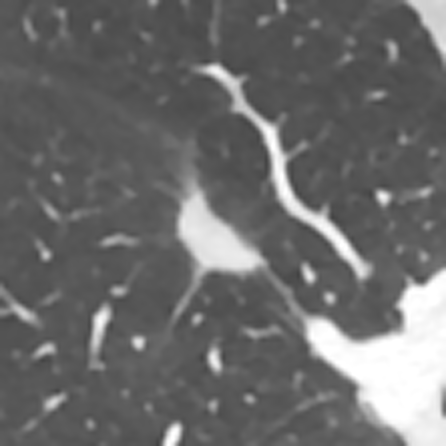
CT of the chest, enlarged axial image, lung window settings.
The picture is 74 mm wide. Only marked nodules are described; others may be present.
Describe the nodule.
There is a solid nodule in the lung, measuring about 16 x 7 mm.